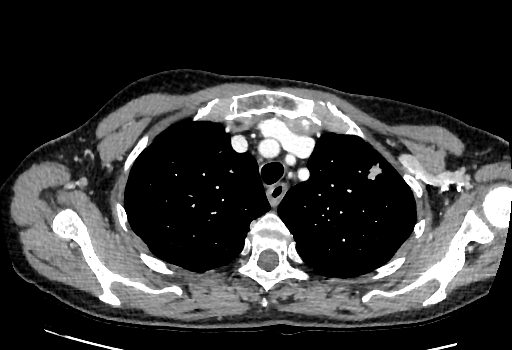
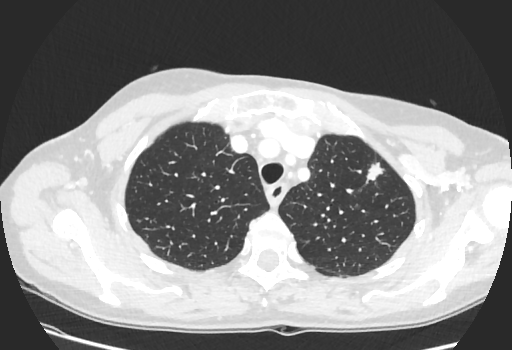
Thoracic CT, contrast-enhanced, axial slice, shown in a soft-tissue window and a lung window.
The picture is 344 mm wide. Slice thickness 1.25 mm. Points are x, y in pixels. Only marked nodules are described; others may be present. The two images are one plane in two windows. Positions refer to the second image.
- Findings: Solid nodule in the left upper lobe, anterior, close to the pleura, about 1.2 x 0.8 cm.
- Appearance: Distance to the pleura is about 5 mm.
- Position: (375, 170).
- Impression: Solid nodule in the left upper lobe, 1.2 cm.